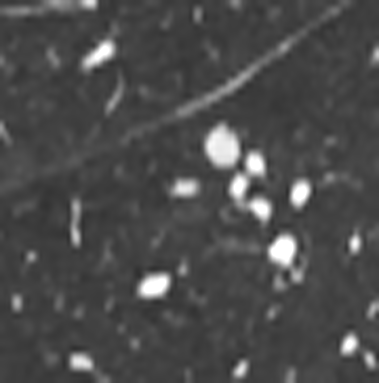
Chest CT, targeted coronal reconstruction, lung window settings.
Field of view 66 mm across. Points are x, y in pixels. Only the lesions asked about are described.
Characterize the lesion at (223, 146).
Round solid nodule, about 7 mm. It is dense throughout, with no ground-glass part.